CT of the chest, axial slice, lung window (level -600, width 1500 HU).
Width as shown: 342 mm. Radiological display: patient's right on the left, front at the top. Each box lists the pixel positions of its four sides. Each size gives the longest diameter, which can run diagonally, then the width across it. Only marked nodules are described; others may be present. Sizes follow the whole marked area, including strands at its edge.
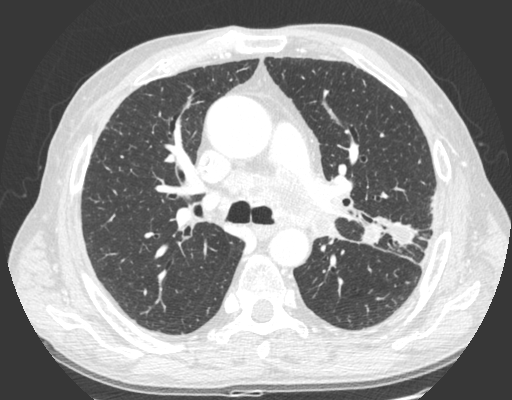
This slice shows a solid lung mass of about 37 by 21 mm in the left mid lung. Position: left=362, top=217, right=416, bottom=244.